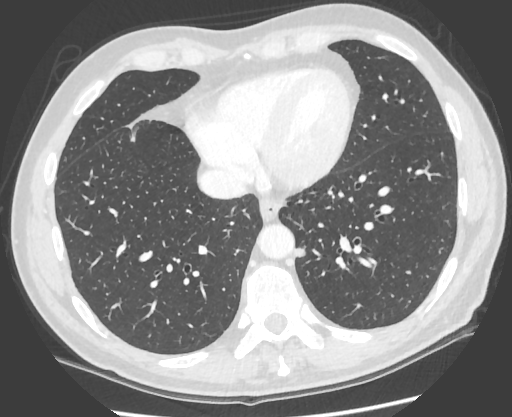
CT of the chest, transverse slice, lung window.
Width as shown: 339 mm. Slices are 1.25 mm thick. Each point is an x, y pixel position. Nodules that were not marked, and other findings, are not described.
{"findings": "A pulmonary nodule is seen in the left lower lung, posterior; it measures about 6 mm on this slice. It is larger on the slices below.", "position": "(297, 253)."}